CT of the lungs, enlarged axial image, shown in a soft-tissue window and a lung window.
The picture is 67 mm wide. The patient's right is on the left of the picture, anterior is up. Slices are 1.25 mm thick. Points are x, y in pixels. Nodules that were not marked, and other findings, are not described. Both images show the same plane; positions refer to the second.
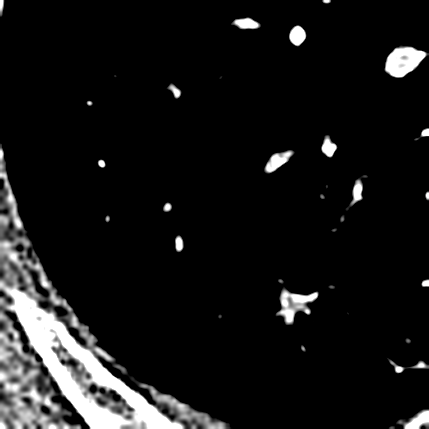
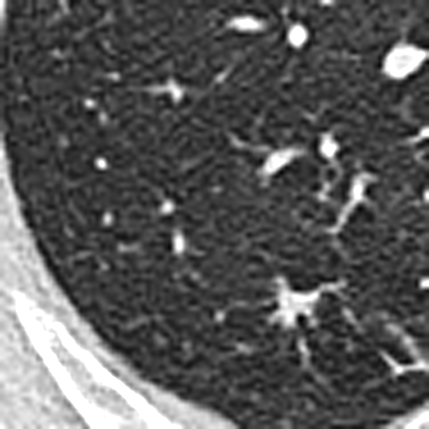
- Findings: This slice shows a solid nodule of about 9 x 6 mm in the lung, surrounded by aerated lung.
- Appearance: It is dense throughout, with no ground-glass part.
- Position: (295, 304).
- Impression: Solid nodule in the lung, mean diameter 8 mm.